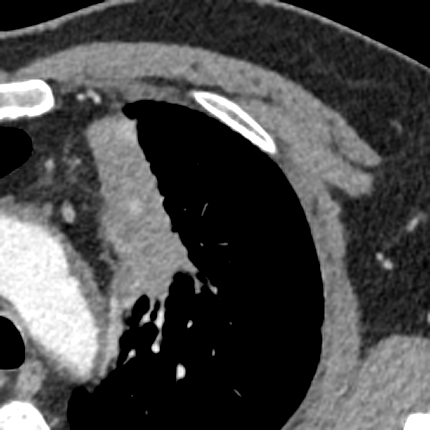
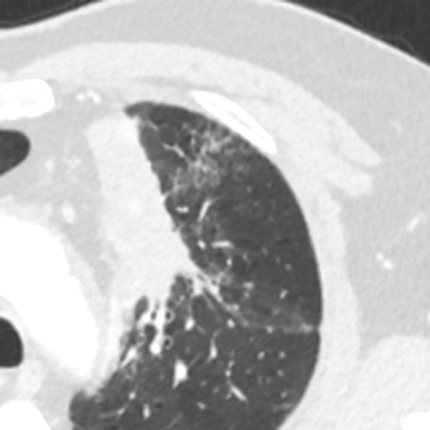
Thoracic CT, magnified transverse slice, shown in a soft-tissue window and a lung window.
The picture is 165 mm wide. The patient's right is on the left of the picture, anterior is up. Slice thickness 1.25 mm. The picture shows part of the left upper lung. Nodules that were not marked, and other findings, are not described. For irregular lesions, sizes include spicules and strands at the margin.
There is an irregular solid lesion in the left upper lung, against the mediastinum or hilum, measuring about 100 by 42 mm. On the soft-tissue window it remains visible, about 60 HU.